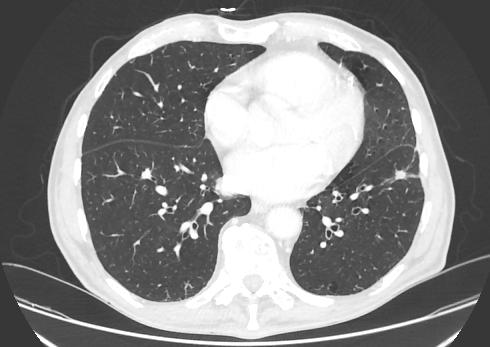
Thoracic CT, contrast-enhanced, whole-chest slice followed by magnified views.
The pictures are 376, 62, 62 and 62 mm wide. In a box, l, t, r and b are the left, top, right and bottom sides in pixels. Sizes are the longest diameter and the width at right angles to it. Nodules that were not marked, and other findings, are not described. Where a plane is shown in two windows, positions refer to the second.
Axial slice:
Solid nodule in the left lower zone, subpleural, about 1.1 x 0.9 cm. It lies within l=395, t=171, r=406, b=180.
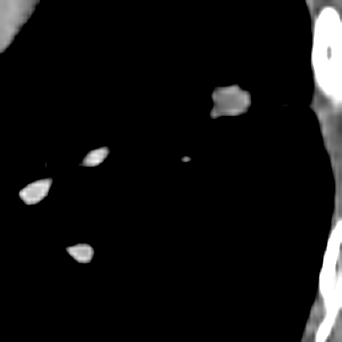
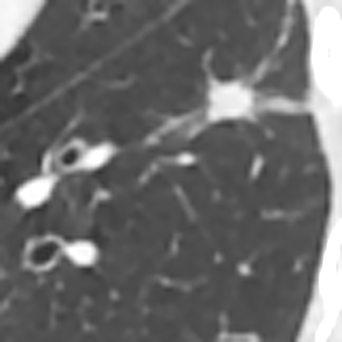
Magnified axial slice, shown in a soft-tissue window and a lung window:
About 1.1 x 0.9 cm here. It lies within l=207, t=84, r=257, b=126.
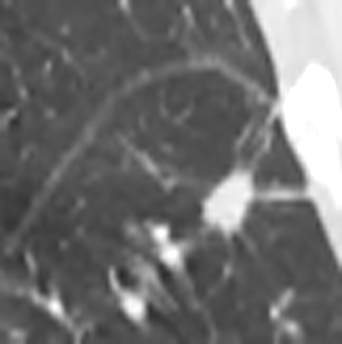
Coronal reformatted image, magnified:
The nodule measures about 1.2 x 0.8 cm here. Position: l=206, t=172, r=256, b=233.
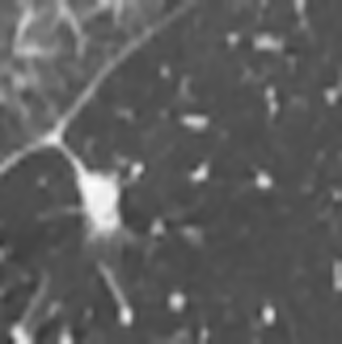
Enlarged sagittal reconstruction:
At this level it is about 1.3 x 0.9 cm. It lies within l=77, t=172, r=124, b=233.
IMPRESSION: Solid nodule in the left lower zone. It measures 1.1 x 0.9 cm on its widest slice and 11 mm from top to bottom, volume about 530 mm³.